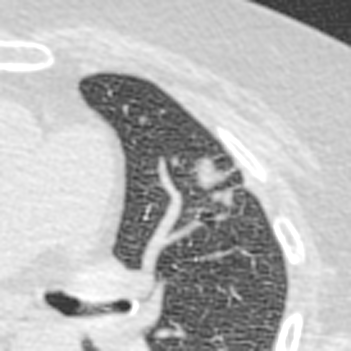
CT of the chest, four magnified axial slices from top to bottom, lung window.
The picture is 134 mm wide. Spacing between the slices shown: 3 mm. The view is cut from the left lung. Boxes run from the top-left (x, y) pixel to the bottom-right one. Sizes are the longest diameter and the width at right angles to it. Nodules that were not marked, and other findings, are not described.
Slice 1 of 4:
Solid lung mass in the left lung, about 13 by 12 mm. Its bounding box is (195, 159) to (227, 191).
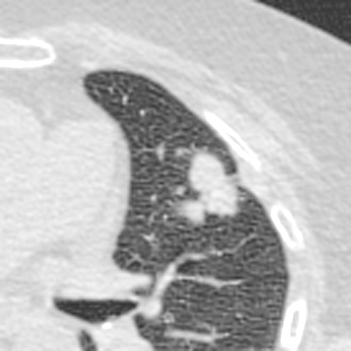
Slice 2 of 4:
At this level it is about 29 by 25 mm. Position: (174, 151) to (240, 224).
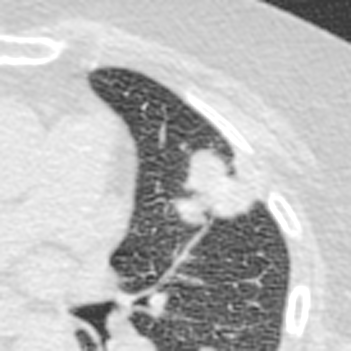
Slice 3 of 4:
The lung mass measures about 38 by 30 mm here. Its bounding box is (169, 149) to (263, 227).
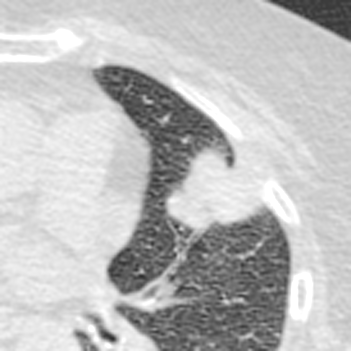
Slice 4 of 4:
About 43 by 31 mm here. It is dense throughout, with no ground-glass part. It lies within (167, 145) to (270, 230).
Conclusion: Solid lung mass in the left lung, up to 43 mm on these images.